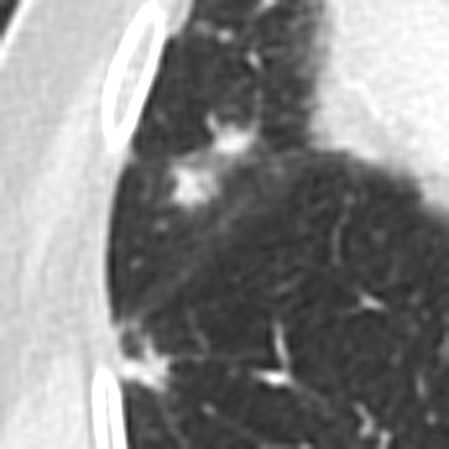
Chest CT, series of three magnified axial images, cranial to caudal, lung window.
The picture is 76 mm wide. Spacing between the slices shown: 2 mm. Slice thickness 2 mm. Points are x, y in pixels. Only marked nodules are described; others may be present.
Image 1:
Three nodules are seen on this slice. (1) Nodule, 9 by 7 mm, abutting the pleura, at (149, 372). (2) 8 mm nodule, close to the pleura, at (199, 186). (3) Nodule, 9 by 6 mm, close to the pleura, at (229, 146).
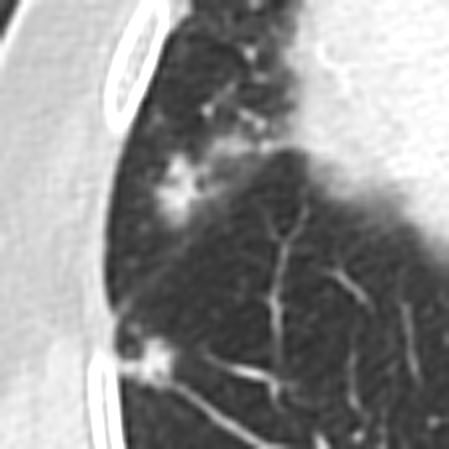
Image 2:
Three nodules are seen on this slice. (1) Nodule, 8 by 5 mm, at (156, 357). (2) Nodule, 12 by 8 mm, close to the pleura, at (176, 205). (3) Nodule, 8 by 3 mm, close to the pleura, at (227, 148).
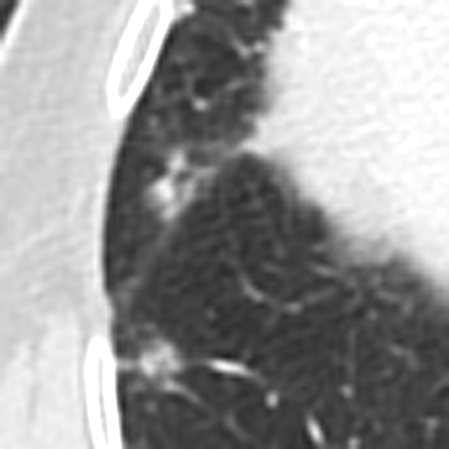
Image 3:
Two nodules are seen on this slice. (1) 6 by 4 mm nodule, at (158, 361). (2) Nodule, 6 by 3 mm, at (164, 190).
Summary: Multiple pulmonary nodules.